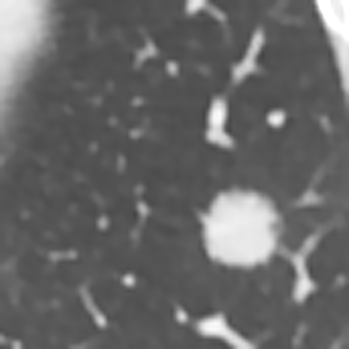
Thoracic CT, targeted axial slice, lung window.
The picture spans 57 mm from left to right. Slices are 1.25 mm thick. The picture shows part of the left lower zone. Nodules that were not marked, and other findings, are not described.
FINDINGS: Solid nodule in the lower zone of the left lung, about 1.1 x 1.1 cm. It is of uniform soft-tissue density and hides the vessels within it.